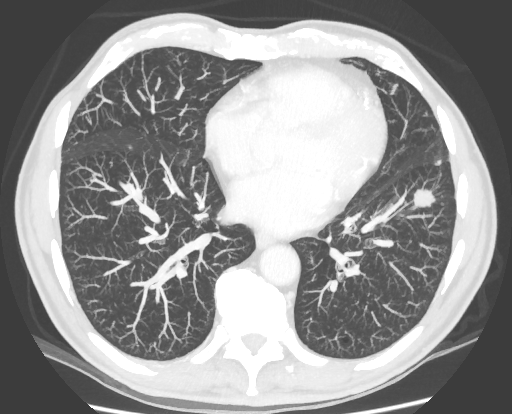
CT of the lungs, axial maximum intensity projection, 11 mm slab, lung window.
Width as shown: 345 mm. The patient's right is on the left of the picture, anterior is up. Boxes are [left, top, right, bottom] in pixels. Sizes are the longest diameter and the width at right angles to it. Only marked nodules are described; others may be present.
Solid nodule in the left lower zone, about 2.2 x 1.6 cm. Its bounding box is [410, 187, 436, 210].